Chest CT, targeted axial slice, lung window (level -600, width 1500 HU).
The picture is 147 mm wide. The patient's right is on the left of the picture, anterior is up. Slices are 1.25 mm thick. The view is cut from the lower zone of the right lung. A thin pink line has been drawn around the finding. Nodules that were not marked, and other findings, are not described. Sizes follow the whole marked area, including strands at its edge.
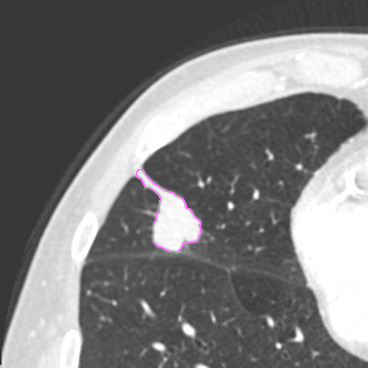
A solid lung mass is seen in the lower zone of the right lung; it measures about 36 by 19 mm on this slice.